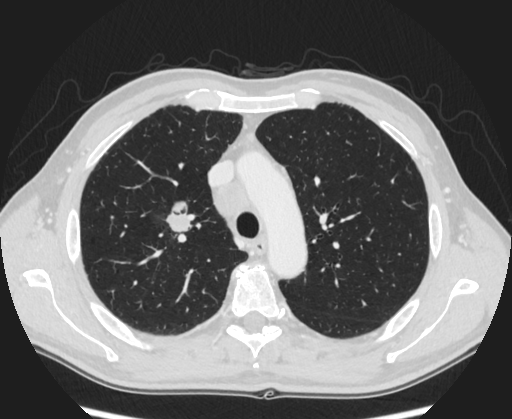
Thoracic CT, contrast-enhanced, transverse slice, lung window (level -450, width 1500 HU).
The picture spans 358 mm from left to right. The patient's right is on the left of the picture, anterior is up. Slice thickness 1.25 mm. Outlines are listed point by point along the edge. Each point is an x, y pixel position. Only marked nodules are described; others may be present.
- Findings: A solid nodule is seen in the right upper lobe; it measures about 17 by 13 mm on this slice.
- Position: Its outline runs through 171,214 167,219 167,222 170,227 177,231 187,231 189,228 189,221 183,215 184,214.